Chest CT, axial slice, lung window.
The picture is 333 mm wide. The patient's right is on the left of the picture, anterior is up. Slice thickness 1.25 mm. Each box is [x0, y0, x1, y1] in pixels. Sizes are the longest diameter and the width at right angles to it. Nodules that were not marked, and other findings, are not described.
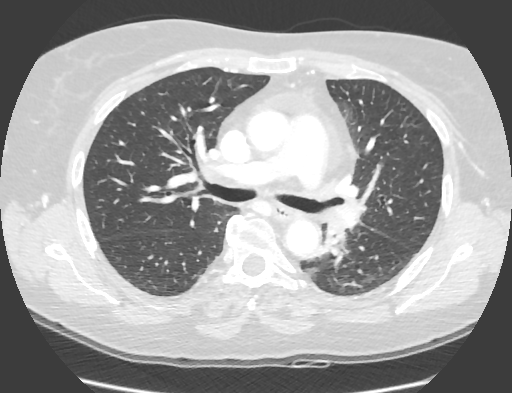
On this image: Solid mass in the mid zone of the left lung, against the mediastinum or hilum, about 29 by 22 mm. It is of uniform soft-tissue density and hides the vessels within it. Position: [320, 203, 362, 234].